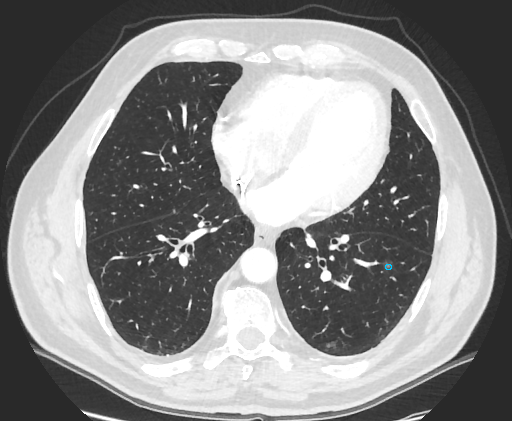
CT of the lungs with intravenous contrast, axial slice, lung window (level -550, width 1400 HU).
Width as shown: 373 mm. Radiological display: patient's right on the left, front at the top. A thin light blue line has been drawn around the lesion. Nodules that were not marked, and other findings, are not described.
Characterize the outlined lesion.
This slice shows a pulmonary nodule of about 4 mm in the left lower zone, surrounded by aerated lung.